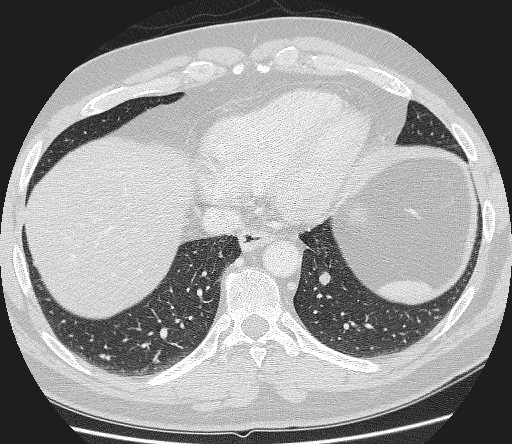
CT of the chest with intravenous contrast, an overview slice, then enlarged views.
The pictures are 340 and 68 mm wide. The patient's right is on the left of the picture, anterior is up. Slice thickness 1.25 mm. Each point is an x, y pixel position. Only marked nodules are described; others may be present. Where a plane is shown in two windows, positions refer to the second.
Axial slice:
Solid nodule in the left basal zone, away from the chest wall, about 9 mm. Location on the image: (324, 279).
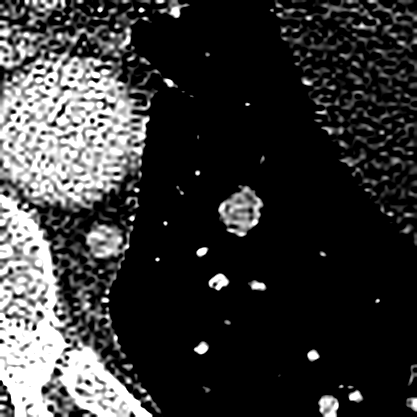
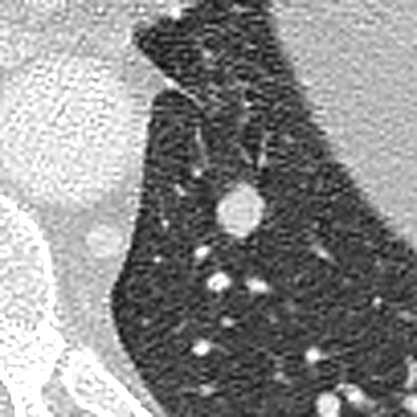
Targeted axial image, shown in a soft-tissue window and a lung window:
This slice shows a solid nodule of about 9 mm in the left basal lung, surrounded by aerated lung. Position: (240, 213).
Impression: Solid nodule in the basal zone of the left lung, up to 9 mm on these images.